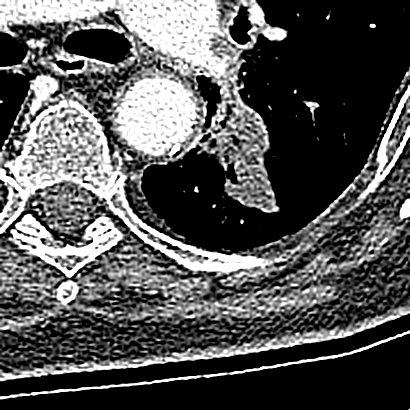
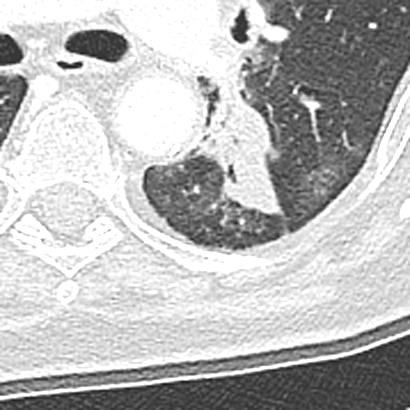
CT of the lungs, magnified axial slice, mediastinal window, then lung window.
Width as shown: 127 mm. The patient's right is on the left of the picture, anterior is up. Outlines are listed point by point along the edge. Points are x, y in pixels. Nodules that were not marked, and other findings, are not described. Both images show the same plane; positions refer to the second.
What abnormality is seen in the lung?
Solid mass in the lung, against the mediastinum or hilum, about 44 x 23 mm.
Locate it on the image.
Its edge follows (225, 85) (196, 146) (197, 152) (220, 168) (227, 180) (227, 193) (234, 200) (277, 219) (283, 216) (283, 205) (267, 165) (267, 127) (240, 102) (235, 90).